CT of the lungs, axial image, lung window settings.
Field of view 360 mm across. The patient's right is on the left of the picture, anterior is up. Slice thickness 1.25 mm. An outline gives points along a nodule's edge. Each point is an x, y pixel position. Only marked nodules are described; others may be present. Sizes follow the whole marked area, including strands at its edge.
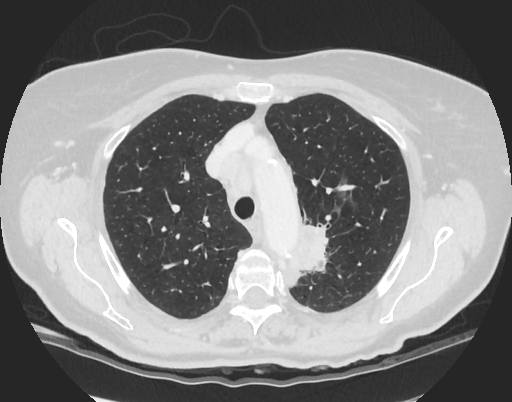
This slice shows a solid mass of about 5.0 x 2.5 cm in the upper zone of the left lung, posteriorly. Outline: (325, 226) (302, 227) (299, 245) (284, 272) (288, 287) (292, 287) (301, 275) (300, 270) (318, 267) (323, 259) (323, 249) (327, 241) (324, 237).